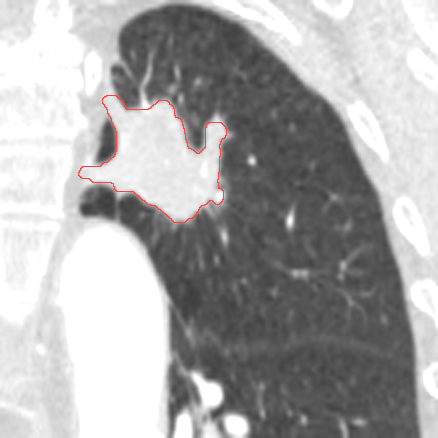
CT of the chest, targeted coronal reformat, lung window settings.
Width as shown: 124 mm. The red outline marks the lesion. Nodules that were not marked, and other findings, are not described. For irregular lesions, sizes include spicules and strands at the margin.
FINDINGS: An irregular solid mass is seen in the lung; it measures about 44 x 37 mm on this plane.
Impression: Solid mass in the lung, 44 mm.